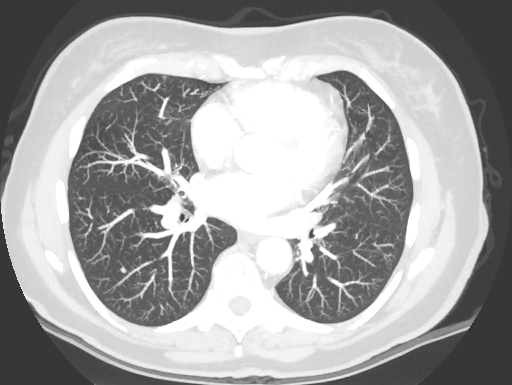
CT of the chest with intravenous contrast, axial MIP over 9 mm, lung window (level -600, width 1500 HU).
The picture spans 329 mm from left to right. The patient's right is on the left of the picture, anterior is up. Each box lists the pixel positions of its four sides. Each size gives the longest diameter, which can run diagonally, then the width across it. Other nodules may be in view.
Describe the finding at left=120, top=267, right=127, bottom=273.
Nodule in the right mid zone, posterior, about 5 mm.